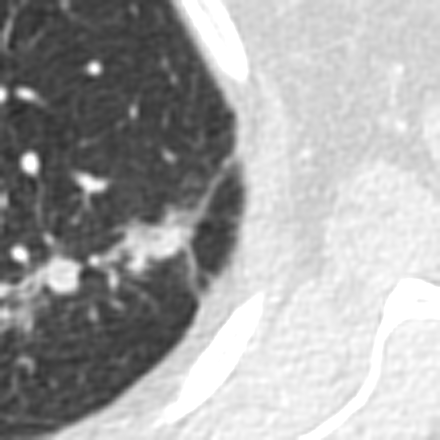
Chest CT, series of four magnified axial images, cranial to caudal, lung window settings.
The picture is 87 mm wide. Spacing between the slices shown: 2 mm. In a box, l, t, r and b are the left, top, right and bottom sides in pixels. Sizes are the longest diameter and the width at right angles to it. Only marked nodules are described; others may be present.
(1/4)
There are two pulmonary nodules on this slice. (1) Solid nodule, 7 mm, within l=46, t=261, r=79, b=292. (2) Nodule, 17 by 10 mm, close to the pleura, within l=118, t=216, r=197, b=272.
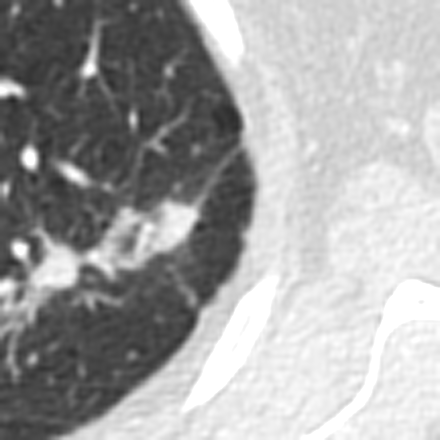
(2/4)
This slice shows two pulmonary nodules. (1) 11 by 9 mm solid nodule, within l=33, t=249, r=80, b=292. (2) Nodule, 13 by 8 mm, within l=151, t=204, r=201, b=256.
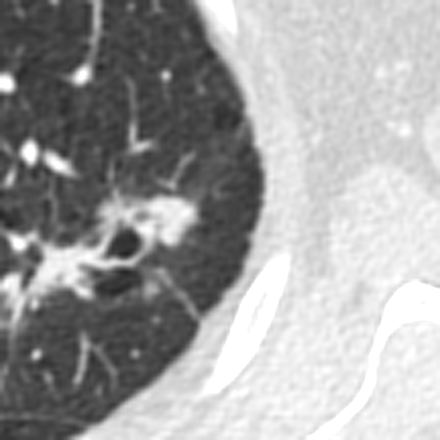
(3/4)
This slice shows two pulmonary nodules. (1) Solid nodule, 16 by 9 mm, surrounded by aerated lung, within l=33, t=245, r=101, b=296. (2) Nodule, 10 by 9 mm, within l=148, t=200, r=197, b=247.
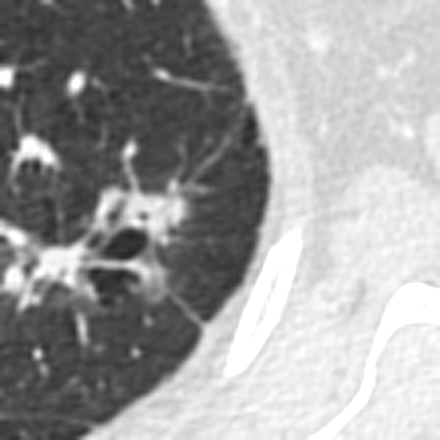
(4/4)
Two nodules are seen on this slice. (1) Solid nodule, 9 by 5 mm, within l=41, t=249, r=85, b=276. (2) Nodule, 13 by 10 mm, within l=122, t=196, r=186, b=239.
Conclusion: These slices show two nodules.